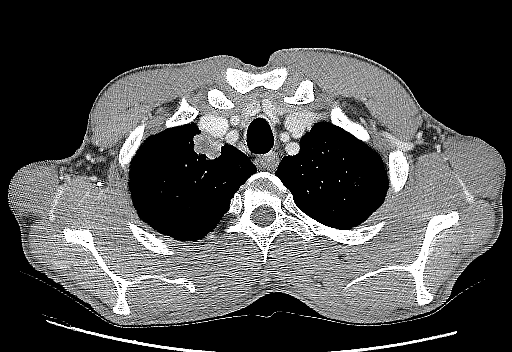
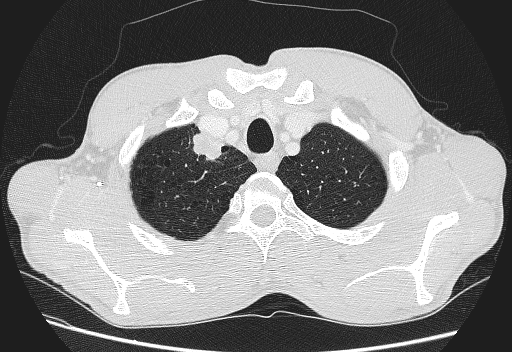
Thoracic CT with intravenous contrast, transverse slice, mediastinal window, then lung window.
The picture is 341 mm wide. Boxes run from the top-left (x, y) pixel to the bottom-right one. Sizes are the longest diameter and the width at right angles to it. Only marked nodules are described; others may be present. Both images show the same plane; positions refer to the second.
Description: Solid nodule in the right upper lobe, anterior, against the mediastinum or hilum, about 22 by 18 mm. It is dense throughout, with no ground-glass part. On the soft-tissue window it remains visible, about 60 HU. It lies within (193, 131) to (225, 159).
Conclusion: Right upper lobe: solid nodule, 22 mm.